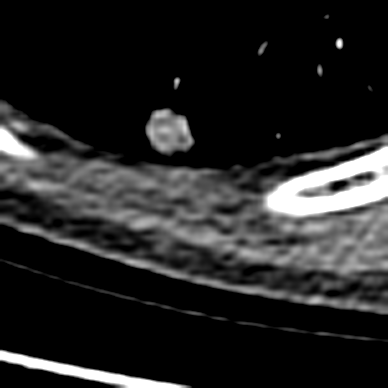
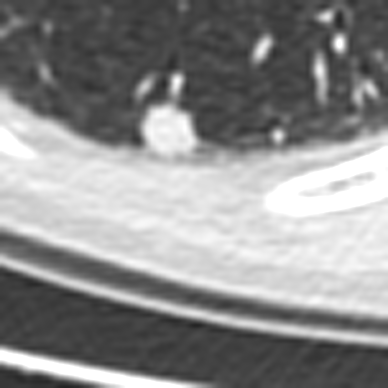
CT of the lungs, magnified axial image, shown in a soft-tissue window and a lung window.
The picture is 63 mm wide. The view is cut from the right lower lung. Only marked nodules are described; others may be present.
This slice shows a rounded solid lung nodule of about 11 x 9 mm in the right lower zone, abutting the pleura.